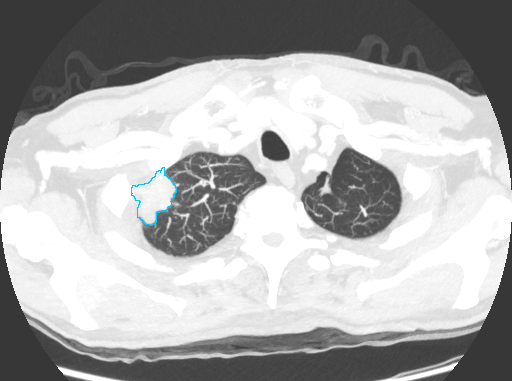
CT of the chest, axial MIP over 10 mm, lung window.
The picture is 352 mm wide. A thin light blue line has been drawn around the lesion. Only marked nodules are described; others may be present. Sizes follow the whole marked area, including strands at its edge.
There is a solid mass in the right upper lobe, measuring about 4.0 x 2.9 cm.